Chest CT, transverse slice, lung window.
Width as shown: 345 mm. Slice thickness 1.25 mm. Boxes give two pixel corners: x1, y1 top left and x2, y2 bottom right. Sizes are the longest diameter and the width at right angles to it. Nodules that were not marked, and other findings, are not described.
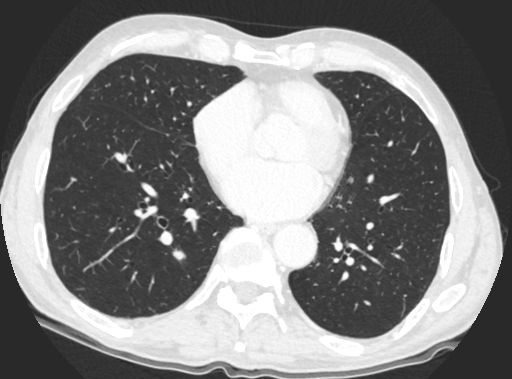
- Findings: There is a solid nodule in the right lung, posterior, measuring about 6 x 4 mm.
- Position: It lies within x1=175 y1=252 x2=182 y2=258.